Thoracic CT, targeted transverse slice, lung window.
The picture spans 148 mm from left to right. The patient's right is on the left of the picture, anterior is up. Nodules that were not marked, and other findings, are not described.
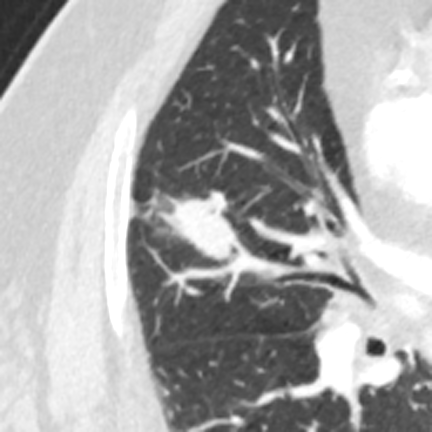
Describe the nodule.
A solid mass is seen in the lung; it measures about 2.7 x 1.5 cm on this slice.